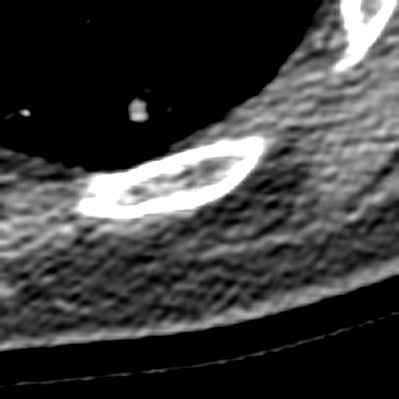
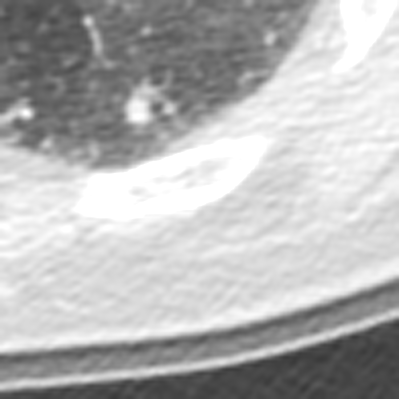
CT of the lungs, targeted transverse slice, mediastinal window, then lung window.
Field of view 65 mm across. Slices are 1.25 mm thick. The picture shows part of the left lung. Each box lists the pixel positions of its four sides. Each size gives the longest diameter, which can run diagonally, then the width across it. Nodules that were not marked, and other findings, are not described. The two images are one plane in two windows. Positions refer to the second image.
Findings: Lung nodule in the left lung, close to the pleura, about 6 mm. Its bounding box is left=122, top=98, right=154, bottom=129.
Conclusion: Lung nodule in the left lung, 5 mm in average diameter.